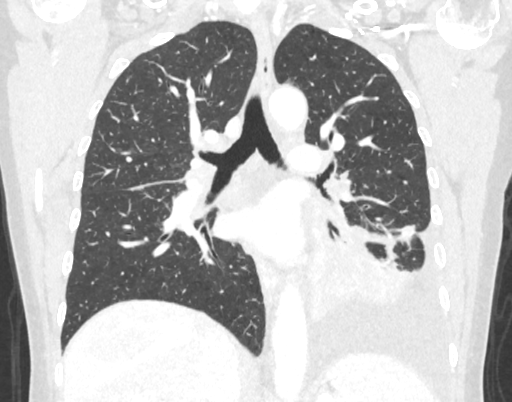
CT of the chest, contrast-enhanced, coronal reformatted image, lung window.
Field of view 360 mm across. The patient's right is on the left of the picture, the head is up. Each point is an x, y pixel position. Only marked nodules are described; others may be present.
FINDINGS: A solid nodule is seen in the left lung; it measures about 0.7 x 0.7 cm on this plane. It is of uniform soft-tissue density and hides the vessels within it. Position: (389, 247).
Summary: 0.7 cm solid nodule in the left lung.